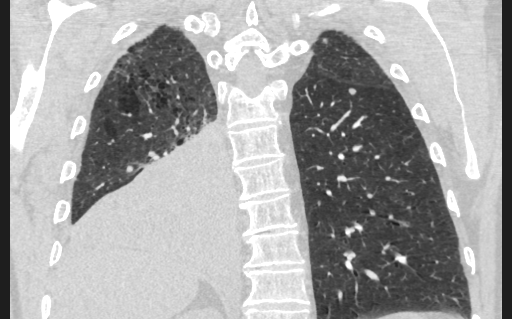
Chest CT, coronal reformat, lung window settings.
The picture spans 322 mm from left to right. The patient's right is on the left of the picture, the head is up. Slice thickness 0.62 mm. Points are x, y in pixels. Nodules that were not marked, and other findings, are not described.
- Findings: Lung nodule in the left lung, about 5 mm.
- Position: It lies at (351, 90).